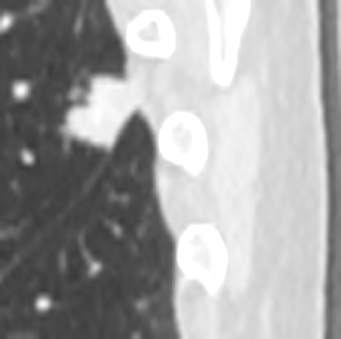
CT of the lungs, sagittal reconstruction, magnified, lung window.
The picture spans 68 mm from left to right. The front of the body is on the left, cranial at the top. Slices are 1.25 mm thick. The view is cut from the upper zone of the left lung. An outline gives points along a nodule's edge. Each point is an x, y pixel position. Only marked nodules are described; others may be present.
This plane shows a solid nodule of about 15 x 13 mm in the upper zone of the left lung. Its outline runs through (97, 75) (88, 104) (71, 107) (70, 128) (94, 143) (112, 143) (137, 109) (139, 95) (121, 75).